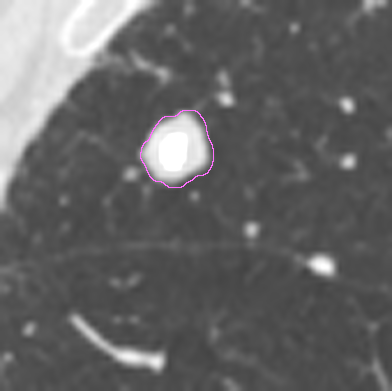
CT of the chest, coronal reformatted image, magnified, lung window.
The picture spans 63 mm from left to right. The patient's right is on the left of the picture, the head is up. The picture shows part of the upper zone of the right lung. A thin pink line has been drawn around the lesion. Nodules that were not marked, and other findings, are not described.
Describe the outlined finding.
This plane shows a nodule of about 12 x 11 mm in the right upper lung.